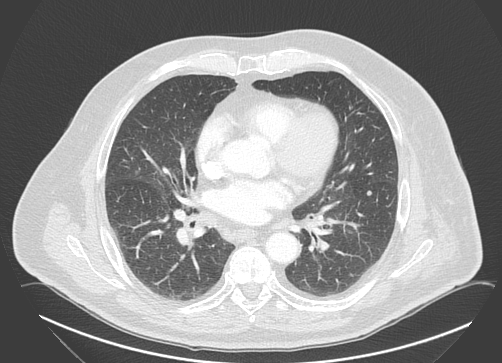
Chest CT with intravenous contrast, six axial slices from top to bottom, lung window (level -600, width 1600 HU).
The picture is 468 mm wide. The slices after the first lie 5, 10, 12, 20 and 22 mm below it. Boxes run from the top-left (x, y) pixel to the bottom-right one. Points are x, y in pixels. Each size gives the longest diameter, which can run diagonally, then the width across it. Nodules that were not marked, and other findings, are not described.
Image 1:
Nodule in the left lung, away from the chest wall, about 0.5 x 0.4 cm. Location on the image: (369, 193).
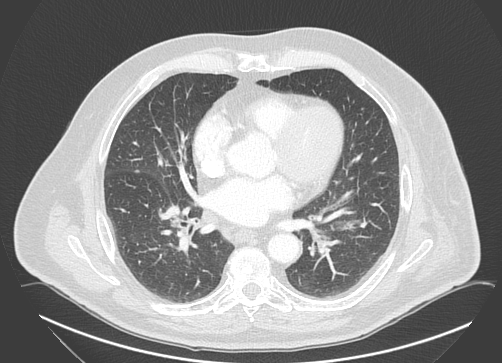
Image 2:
A nodule is seen in the mid zone of the right lung; it measures about 0.6 x 0.3 cm on this slice. Position: (134, 170) to (140, 172).
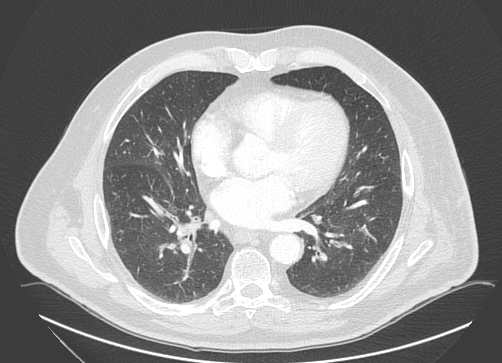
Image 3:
There is a nodule in the right lung, away from the chest wall, measuring about 0.4 x 0.3 cm. Position: (124, 152).
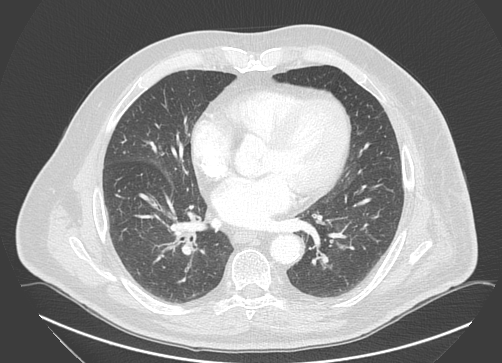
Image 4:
Two nodules are seen on this slice. (1) Nodule, 0.3 x 0.3 cm, in the right lung, at (119, 191). (2) Nodule, 0.4 x 0.4 cm, in the right lung, away from the chest wall, at (124, 152).
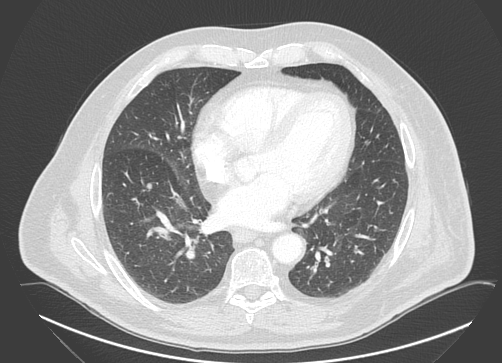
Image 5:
This slice shows a nodule of about 0.6 x 0.6 cm in the right lung. Location on the image: (149, 186).
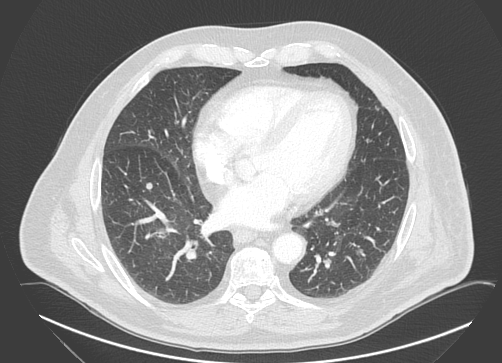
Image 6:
Nodule in the right lung, away from the chest wall, about 0.7 x 0.7 cm. Its bounding box is (146, 182) to (152, 189).
Impression: These slices show multiple nodules in both lungs.